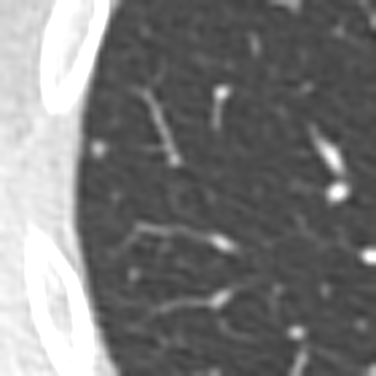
CT of the lungs, axial image, magnified, lung window settings.
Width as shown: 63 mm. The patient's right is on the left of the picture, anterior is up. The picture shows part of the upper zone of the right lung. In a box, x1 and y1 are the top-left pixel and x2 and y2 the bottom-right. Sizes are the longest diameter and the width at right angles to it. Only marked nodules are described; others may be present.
On this image: There is a pulmonary nodule in the right upper lung, measuring about 4 mm. It lies within x1=91 y1=140 x2=106 y2=160.